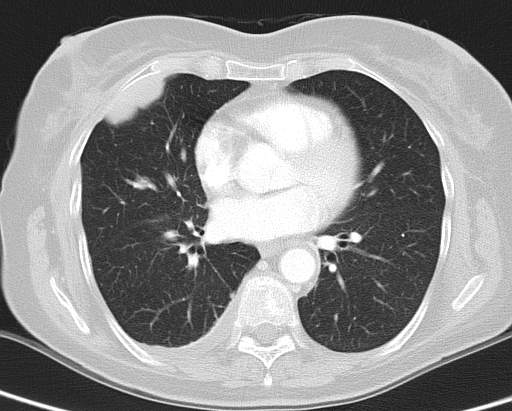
Thoracic CT, transverse slice, lung window (level -450, width 1500 HU).
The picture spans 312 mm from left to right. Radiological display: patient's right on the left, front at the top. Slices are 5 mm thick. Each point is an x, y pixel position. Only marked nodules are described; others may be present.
Findings: There are two pulmonary lesions on this slice. (1) 5.2 x 1.6 cm elongated opacity in the right lung, anterior, abutting the pleura, at (150, 91). (2) Solid nodule, 1.0 x 0.9 cm, in the right lung, away from the chest wall, at (141, 183).
Summary: Two pulmonary lesions in the right lung, the largest 5.2 cm on this slice.